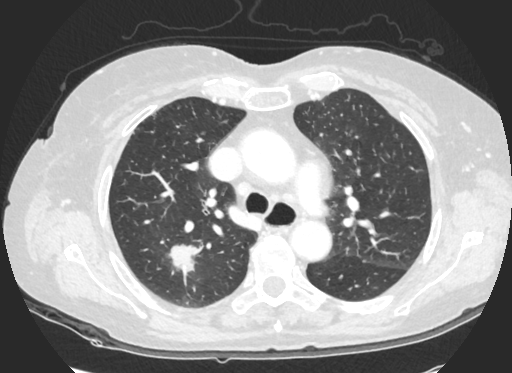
CT of the chest, contrast-enhanced, axial image, lung window settings.
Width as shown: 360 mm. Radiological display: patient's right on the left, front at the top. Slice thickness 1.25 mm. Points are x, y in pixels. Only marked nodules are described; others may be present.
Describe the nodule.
A solid nodule is seen in the right lung, posterior, surrounded by aerated lung; it measures about 21 by 20 mm on this slice.
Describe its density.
It is dense throughout, with no ground-glass part.
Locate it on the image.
It lies at (182, 255).